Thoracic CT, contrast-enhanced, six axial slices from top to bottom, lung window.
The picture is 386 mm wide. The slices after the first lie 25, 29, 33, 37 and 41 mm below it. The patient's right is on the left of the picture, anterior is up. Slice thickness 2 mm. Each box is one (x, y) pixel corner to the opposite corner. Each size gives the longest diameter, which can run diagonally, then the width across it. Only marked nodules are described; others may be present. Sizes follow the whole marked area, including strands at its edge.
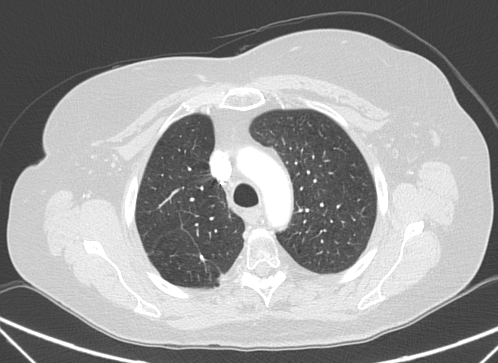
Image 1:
No nodule is marked on this slice.
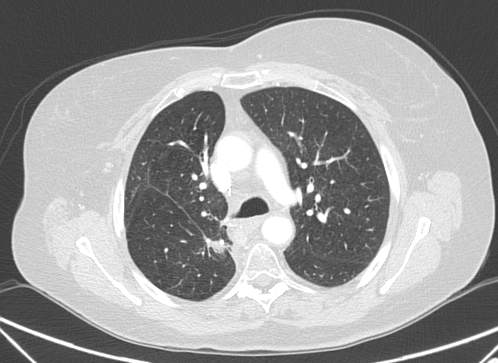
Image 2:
There is a solid mass in the right mid lung, posterior, measuring about 1.2 x 0.8 cm. Position: (212, 242) to (224, 253).
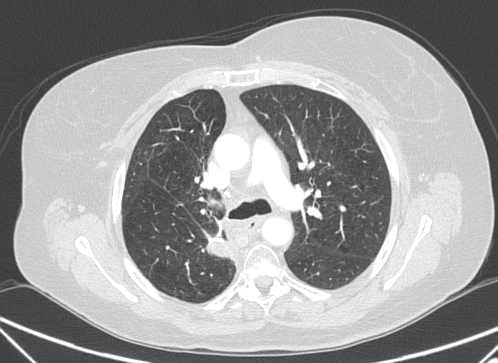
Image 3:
Solid mass in the right mid zone, posterior, about 3.0 x 1.4 cm. Location on the image: (209, 242) to (241, 270).
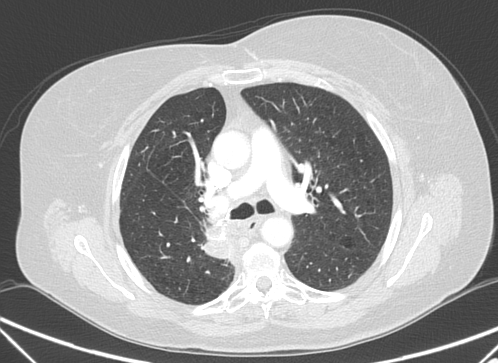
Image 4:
There is a solid mass in the mid zone of the right lung, posteriorly, measuring about 2.9 x 1.7 cm. Position: (205, 242) to (236, 266).
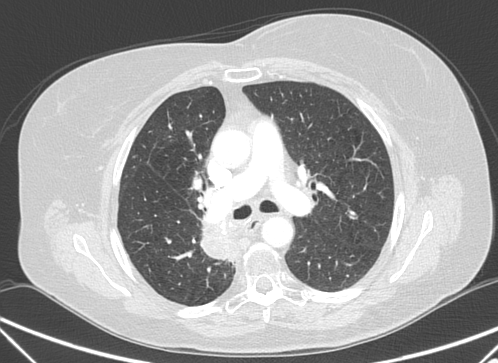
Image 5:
A solid mass is seen in the mid zone of the right lung, posterior; it measures about 2.9 x 1.8 cm on this slice. Position: (202, 236) to (239, 261).
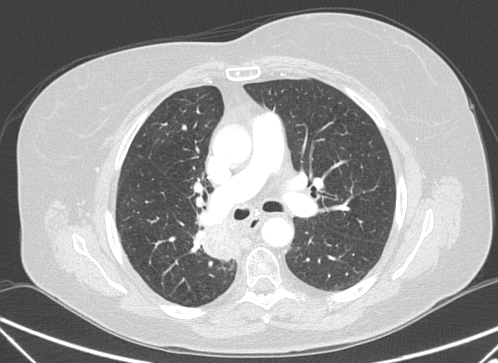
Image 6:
This slice shows a rounded solid mass of about 3.0 x 2.7 cm in the right mid zone, posterior, against the mediastinum or hilum. Location on the image: (204, 222) to (239, 259).
Summary: Solid mass in the right mid lung, up to 3.0 cm on these images.